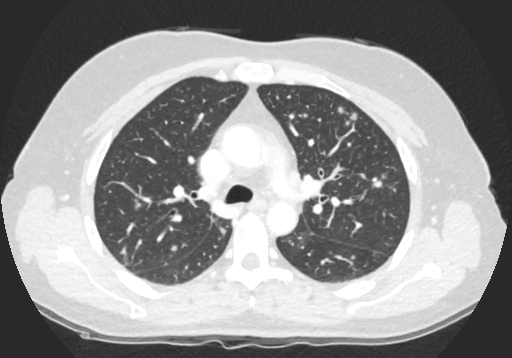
Chest CT with intravenous contrast, axial slice, lung window (level -550, width 1400 HU).
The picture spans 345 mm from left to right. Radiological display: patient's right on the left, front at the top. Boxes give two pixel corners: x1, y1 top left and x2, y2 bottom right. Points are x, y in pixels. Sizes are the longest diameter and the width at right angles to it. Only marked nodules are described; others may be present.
At least eight nodules are seen on this slice. (1) Pulmonary nodule, 6 mm, in the right upper lung, away from the chest wall, within x1=134 y1=201 x2=142 y2=209. (2) 5 mm pulmonary nodule in the upper zone of the right lung, posteriorly, surrounded by aerated lung, within x1=170 y1=245 x2=177 y2=251. (3) Pulmonary nodule, 6 x 4 mm, in the upper zone of the right lung, posteriorly, within x1=221 y1=227 x2=227 y2=235. (4) Pulmonary nodule, 5 mm, in the upper zone of the left lung, anterior, at (292, 116). (5) Pulmonary nodule, 7 x 5 mm, in the upper zone of the left lung, anteriorly, peripheral, within x1=338 y1=106 x2=344 y2=115. (6) Irregular nodule or cluster of touching nodules, 7 x 5 mm, in the left upper lung, anterior, subpleural, within x1=345 y1=112 x2=357 y2=125. (7) Pulmonary nodule, 4 mm, in the left upper lung, posterior, at (353, 258). (8) Pulmonary nodule, 6 mm, in the left upper zone, surrounded by aerated lung, within x1=374 y1=181 x2=382 y2=188.